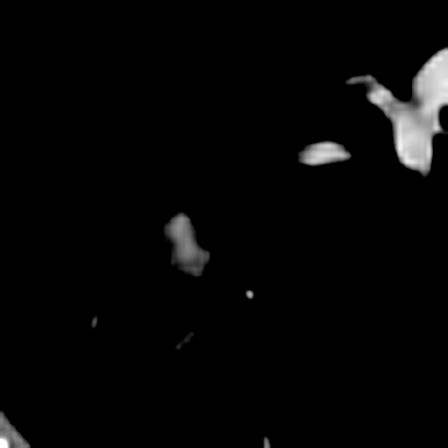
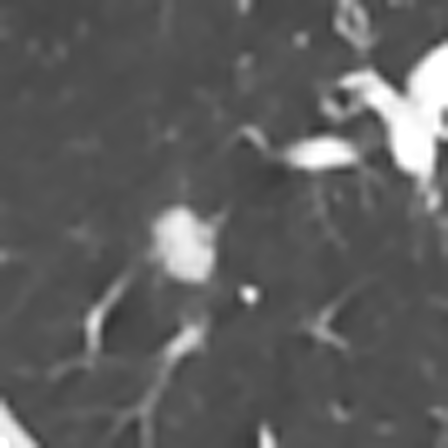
Chest CT, transverse slice, magnified, mediastinal window, then lung window.
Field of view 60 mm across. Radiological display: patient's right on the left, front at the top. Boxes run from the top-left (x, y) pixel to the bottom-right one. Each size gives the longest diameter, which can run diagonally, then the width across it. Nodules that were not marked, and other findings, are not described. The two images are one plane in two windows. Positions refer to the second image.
{"findings": "Solid nodule in the lung, away from the chest wall, about 1.2 x 0.8 cm.", "position": "It lies within (160, 207) to (220, 287).", "impression": "1.2 cm solid nodule in the lung."}